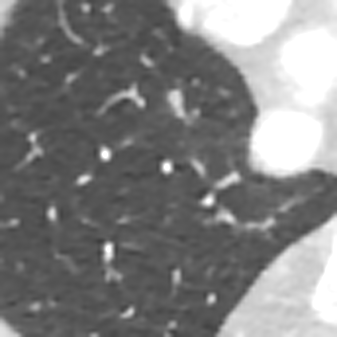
Thoracic CT, magnified axial slice, lung window settings.
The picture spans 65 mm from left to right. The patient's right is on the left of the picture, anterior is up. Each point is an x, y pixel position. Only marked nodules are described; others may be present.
FINDINGS: A nodule is seen in the lung, away from the chest wall; it measures about 6 x 4 mm on this slice. Location on the image: (178, 101).